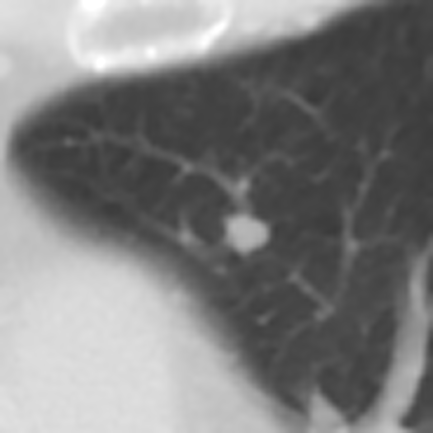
Thoracic CT, axial slice, magnified, lung window (level -500, width 1500 HU).
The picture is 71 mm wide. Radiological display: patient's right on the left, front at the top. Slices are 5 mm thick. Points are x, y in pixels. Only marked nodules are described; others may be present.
Description: A nodule is seen in the lung, surrounded by aerated lung; it measures about 7 mm on this slice. It lies at (251, 233).
Summary: 7 mm nodule in the lung.